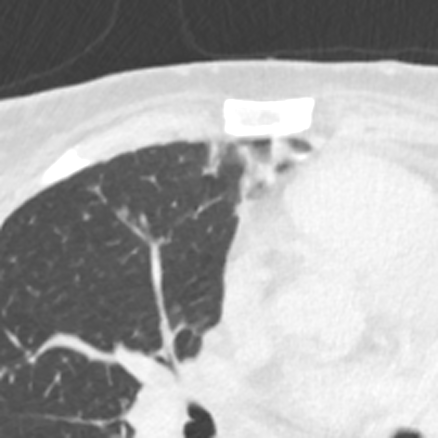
CT of the chest, transverse slice, magnified, lung window.
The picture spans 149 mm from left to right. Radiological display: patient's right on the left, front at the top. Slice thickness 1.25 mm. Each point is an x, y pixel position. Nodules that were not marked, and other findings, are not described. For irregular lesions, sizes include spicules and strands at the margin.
FINDINGS: This slice shows at least two nodules. (1) Nodule, 5 mm, away from the chest wall, at (123, 214). (2) Cluster of touching nodules or irregular nodule, 25 x 17 mm, at (259, 166).
IMPRESSION: Multiple pulmonary nodules, up to 25 mm here.